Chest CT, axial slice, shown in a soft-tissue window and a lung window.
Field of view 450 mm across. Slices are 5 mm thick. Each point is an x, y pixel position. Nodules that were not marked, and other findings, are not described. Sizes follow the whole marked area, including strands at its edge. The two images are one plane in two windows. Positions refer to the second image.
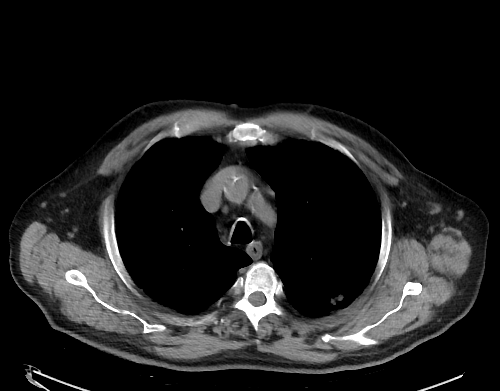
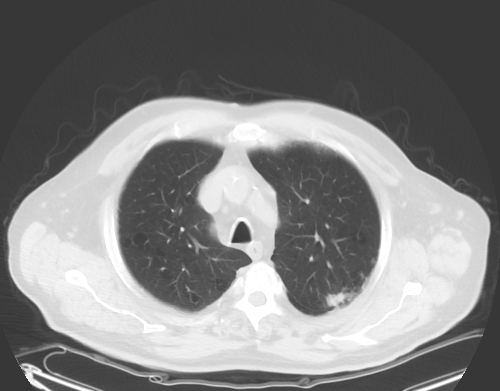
A mass is seen in the upper zone of the left lung, posterior, against the costal pleura; it measures about 3.0 x 1.5 cm on this slice. It lies at (335, 299).